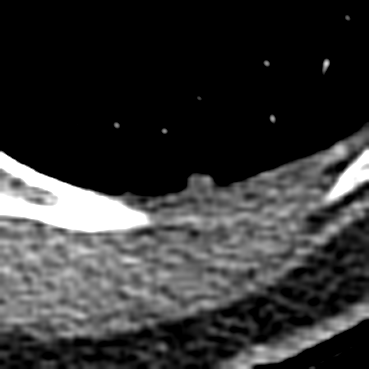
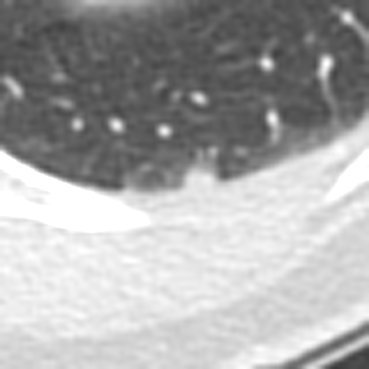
Chest CT, axial image, magnified, mediastinal window, then lung window.
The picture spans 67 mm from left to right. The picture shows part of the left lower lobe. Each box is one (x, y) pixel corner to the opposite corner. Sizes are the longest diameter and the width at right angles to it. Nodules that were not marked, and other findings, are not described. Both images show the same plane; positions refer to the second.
FINDINGS: A solid pulmonary nodule is seen in the left lower lobe, against the costal pleura; it measures about 6 x 4 mm on this slice. Its bounding box is (185, 166) to (220, 188).
Conclusion: Solid pulmonary nodule in the left lower lobe, 6 mm.